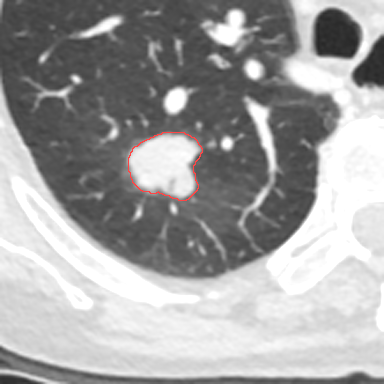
Thoracic CT, enlarged axial slice, lung window (level -550, width 1400 HU).
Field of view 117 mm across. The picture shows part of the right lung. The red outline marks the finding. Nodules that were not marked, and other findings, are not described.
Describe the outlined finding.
There is a solid nodule in the right lung, surrounded by aerated lung, measuring about 22 x 21 mm.
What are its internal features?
It is dense throughout, with no ground-glass part.